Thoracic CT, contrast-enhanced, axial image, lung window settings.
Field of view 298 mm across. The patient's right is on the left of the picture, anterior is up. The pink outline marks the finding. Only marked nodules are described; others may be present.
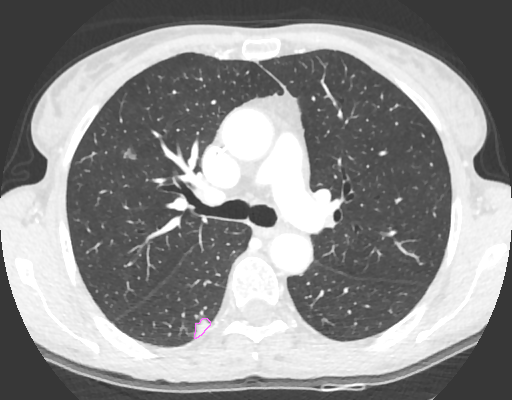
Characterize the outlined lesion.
This slice shows a solid pulmonary nodule of about 13 x 7 mm in the right lung, posteriorly.